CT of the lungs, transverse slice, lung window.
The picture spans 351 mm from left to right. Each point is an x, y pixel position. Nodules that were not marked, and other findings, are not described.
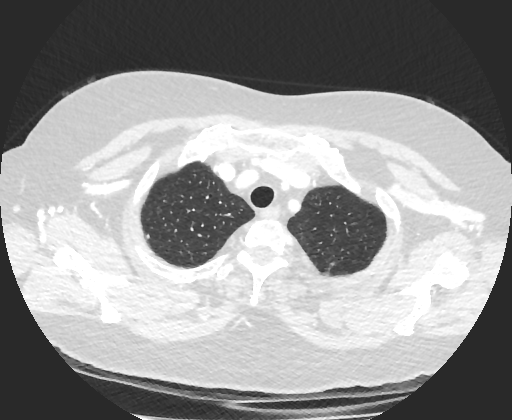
Findings: A nodule is seen in the right upper lobe; it measures about 4 mm on this slice. It lies at (148, 236).
Summary: 4 mm nodule in the right upper lobe.